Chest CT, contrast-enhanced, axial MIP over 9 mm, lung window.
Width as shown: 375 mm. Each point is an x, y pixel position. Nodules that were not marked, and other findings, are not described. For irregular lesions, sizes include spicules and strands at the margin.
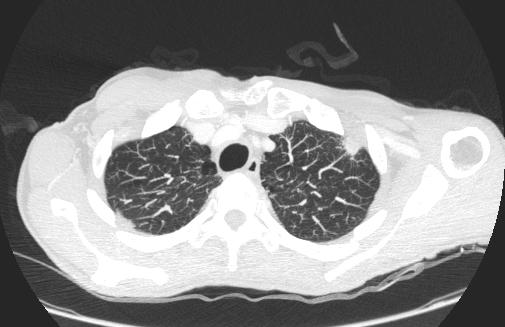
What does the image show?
An irregularly shaped solid lung nodule is seen in the left upper zone, anterior; it measures about 2.2 x 1.8 cm on this projection.
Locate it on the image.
Position: (352, 147).